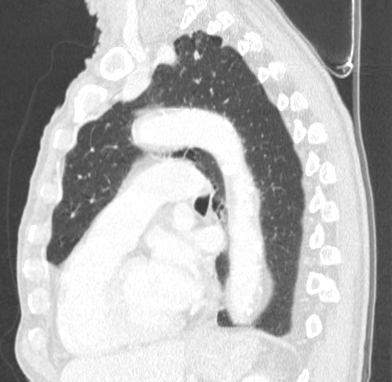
CT of the lungs, contrast-enhanced, sagittal reformatted image, lung window.
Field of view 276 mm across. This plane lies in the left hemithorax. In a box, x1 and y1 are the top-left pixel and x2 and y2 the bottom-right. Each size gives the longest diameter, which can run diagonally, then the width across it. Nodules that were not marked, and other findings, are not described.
- Findings: A lung nodule is seen in the left lung; it measures about 6 mm on this plane.
- Position: Its bounding box is x1=194 y1=52 x2=200 y2=59.